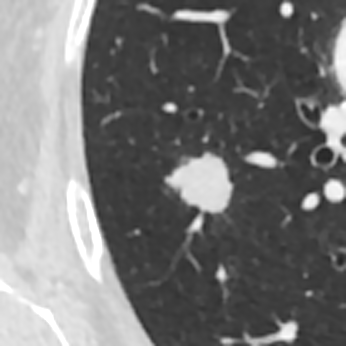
Chest CT, magnified transverse slice, lung window.
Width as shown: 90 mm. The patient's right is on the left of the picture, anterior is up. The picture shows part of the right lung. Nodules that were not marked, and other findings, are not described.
FINDINGS: Solid lung nodule in the right lung, away from the chest wall, about 18 by 16 mm.
Impression: Solid lung nodule in the right lung, 18 mm.